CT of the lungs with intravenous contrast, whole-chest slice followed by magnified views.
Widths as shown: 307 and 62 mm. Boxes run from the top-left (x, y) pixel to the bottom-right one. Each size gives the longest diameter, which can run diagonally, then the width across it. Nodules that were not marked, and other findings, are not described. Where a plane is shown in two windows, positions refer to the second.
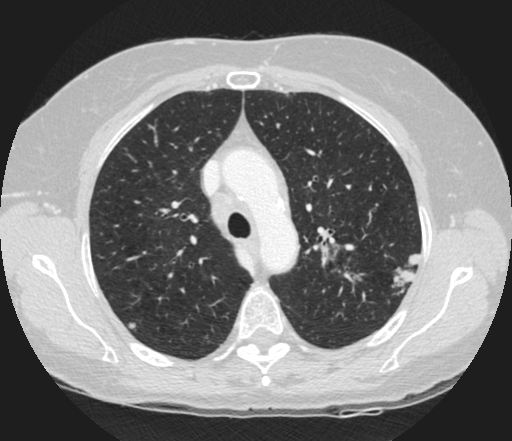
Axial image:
At least three nodules are seen on this slice. (1) 4 mm nodule in the upper zone of the right lung, posterior, within (129, 323) to (135, 327). (2) 13 by 6 mm irregular nodule or cluster of touching nodules in the left upper zone, posteriorly, within (395, 274) to (415, 284). (3) 6 mm solid nodule in the left upper zone, posterior, within (409, 257) to (417, 264).
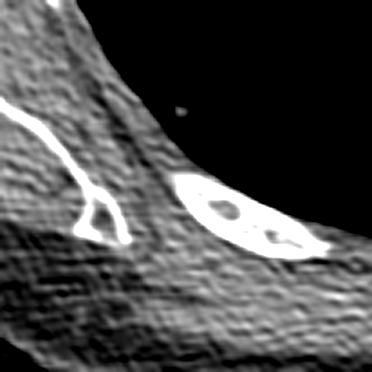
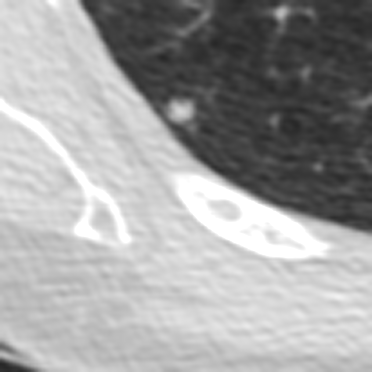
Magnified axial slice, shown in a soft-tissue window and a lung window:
This slice shows a nodule of about 4 mm in the upper zone of the right lung. Its bounding box is (170, 101) to (194, 118).
Conclusion: Multiple pulmonary nodules in both lungs.